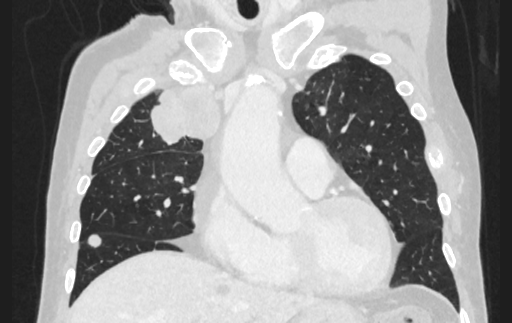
CT of the lungs, coronal reconstruction, lung window.
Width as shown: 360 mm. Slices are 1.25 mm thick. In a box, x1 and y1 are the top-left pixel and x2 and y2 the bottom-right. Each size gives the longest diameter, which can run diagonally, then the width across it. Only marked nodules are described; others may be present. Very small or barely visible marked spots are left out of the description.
There is a round solid nodule in the lower zone of the right lung, measuring about 9 mm. It is dense throughout, with no ground-glass part. Location on the image: x1=90 y1=235 x2=100 y2=245.